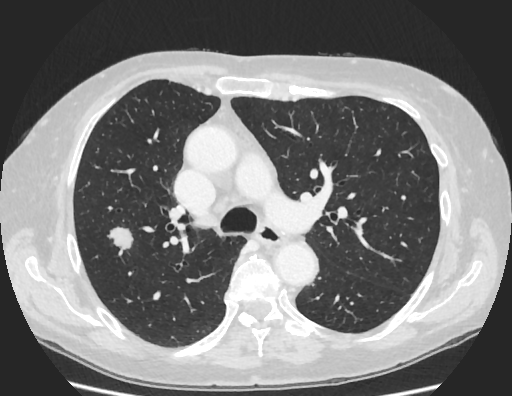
Chest CT, axial image, lung window settings.
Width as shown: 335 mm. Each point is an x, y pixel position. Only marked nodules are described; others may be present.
Solid nodule in the right lung, surrounded by aerated lung, about 18 by 15 mm. It is dense throughout, with no ground-glass part. Position: (122, 238).